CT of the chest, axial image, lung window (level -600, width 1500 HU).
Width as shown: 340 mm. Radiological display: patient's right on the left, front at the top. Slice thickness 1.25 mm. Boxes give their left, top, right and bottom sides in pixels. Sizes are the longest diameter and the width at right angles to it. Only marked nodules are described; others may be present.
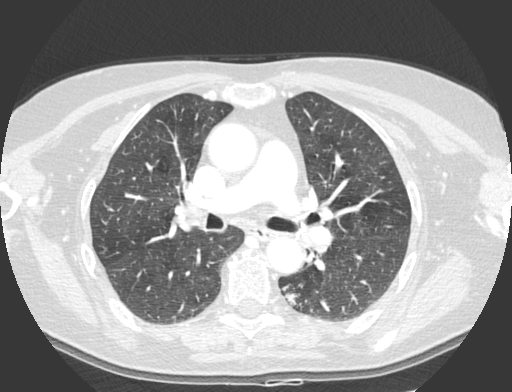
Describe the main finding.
A solid nodule is seen in the left lung, posterior; it measures about 10 by 9 mm on this slice.
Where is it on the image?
Position: left=285, top=293, right=298, bottom=305.